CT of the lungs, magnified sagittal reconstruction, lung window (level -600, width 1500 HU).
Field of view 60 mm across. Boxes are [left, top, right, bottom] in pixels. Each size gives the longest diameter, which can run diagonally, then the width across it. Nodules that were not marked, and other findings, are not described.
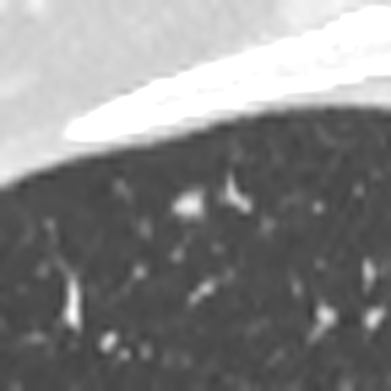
Description: This plane shows a nodule of about 6 mm in the lung. It lies within [174, 187, 205, 219].
Summary: Nodule in the lung, mean diameter 6 mm.